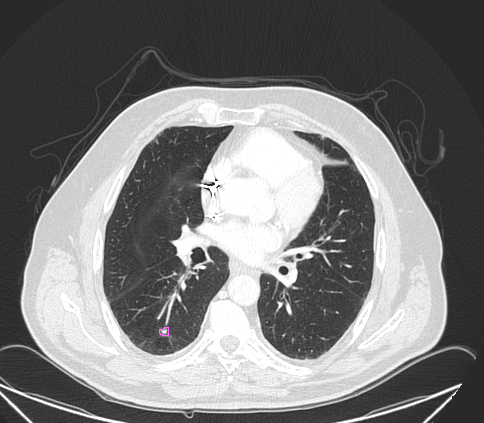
CT of the chest, axial slice at the level of the middle lung zones, lung window (level -550, width 1400 HU).
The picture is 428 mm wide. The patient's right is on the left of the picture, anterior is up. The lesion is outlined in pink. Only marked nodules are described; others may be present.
There is a lung nodule in the right mid zone, posterior, surrounded by aerated lung, measuring about 0.7 x 0.6 cm.